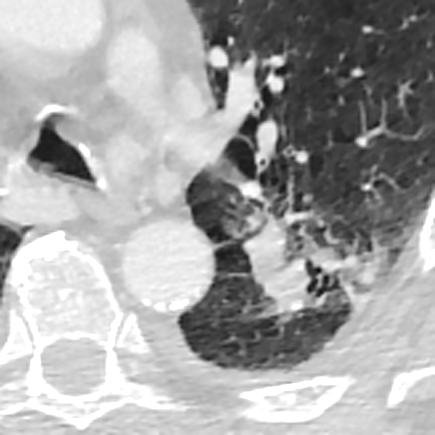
Chest CT, series of six enlarged axial images, cranial to caudal, lung window (level -450, width 1500 HU).
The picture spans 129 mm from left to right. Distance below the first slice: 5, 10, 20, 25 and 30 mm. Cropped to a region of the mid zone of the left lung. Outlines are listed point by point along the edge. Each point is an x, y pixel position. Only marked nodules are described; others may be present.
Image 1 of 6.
This slice shows a solid mass of about 21 by 14 mm in the left mid zone. Its outline runs through 274,215 268,218 265,229 247,242 247,256 255,280 260,285 268,284 291,260 288,224.
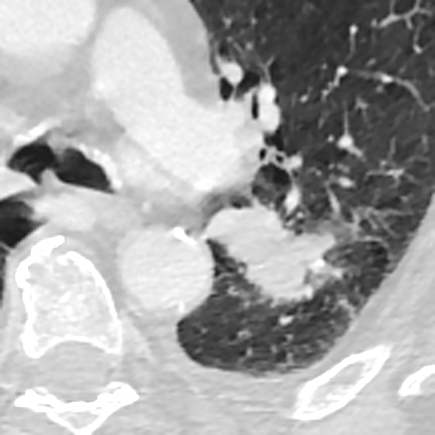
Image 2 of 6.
The mass measures about 43 by 28 mm here. Its outline runs through 204,235 223,248 234,269 253,283 273,307 306,304 341,277 325,257 336,244 332,236 322,231 296,231 274,210 255,204 221,210.
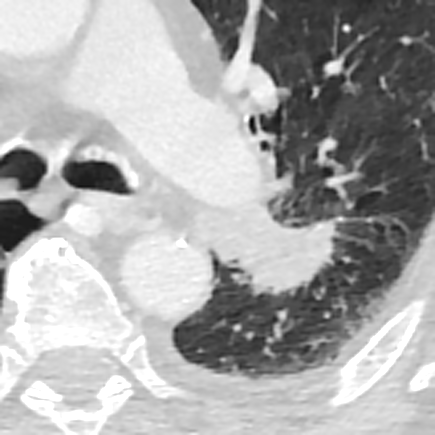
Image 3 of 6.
At this level it is about 43 by 26 mm. Its edge follows 194,226 212,255 244,272 255,293 290,296 306,288 327,270 336,250 334,220 287,228 272,220 269,210 260,204 203,212.
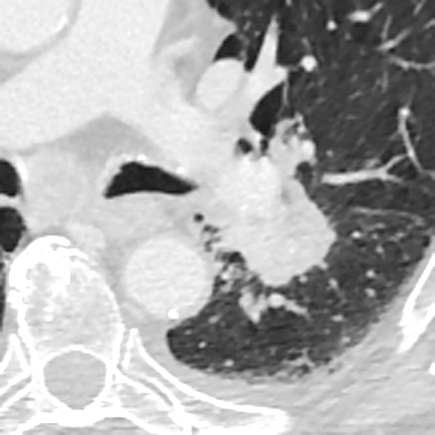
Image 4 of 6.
The mass measures about 36 by 31 mm here. Its edge follows 296,181 289,184 286,198 274,215 260,223 236,225 218,236 218,248 223,253 238,257 255,277 272,288 282,288 319,267 336,242 335,225.
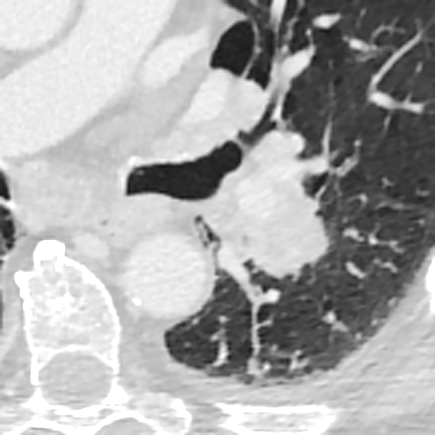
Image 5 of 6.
It measures about 30 by 30 mm on this slice. Outline: 303,183 290,183 278,206 265,219 245,228 237,228 231,234 237,254 248,267 268,277 287,278 317,264 330,251 331,236 323,221 322,204.
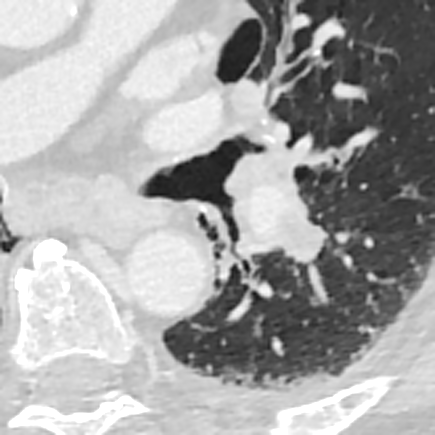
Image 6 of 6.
The mass measures about 20 by 18 mm here. Outline: 299,204 263,242 263,248 276,251 300,264 309,264 325,248 330,234 313,225 307,218 308,206.
Conclusion: Solid mass in the left mid lung, up to 43 mm on these images.